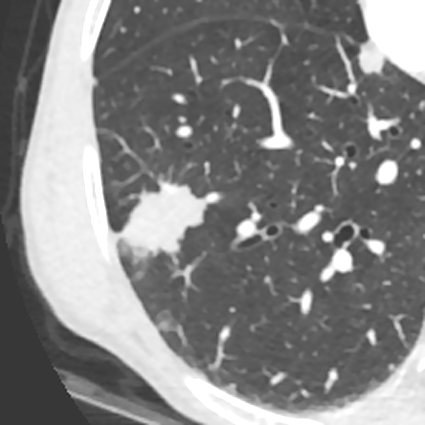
Thoracic CT, axial image, magnified, lung window settings.
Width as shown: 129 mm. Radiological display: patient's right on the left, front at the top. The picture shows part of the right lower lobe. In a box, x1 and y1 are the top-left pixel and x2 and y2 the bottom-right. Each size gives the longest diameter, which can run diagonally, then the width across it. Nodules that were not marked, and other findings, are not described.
Description: Two nodules are seen on this slice. (1) Solid nodule, 2.7 x 2.1 cm, in the right lower lobe, within x1=123 y1=184 x2=204 y2=254. (2) 1.0 x 0.8 cm nodule in the right lung, within x1=360 y1=42 x2=382 y2=75.
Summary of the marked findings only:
Two pulmonary nodules, the largest 2.7 cm on this slice.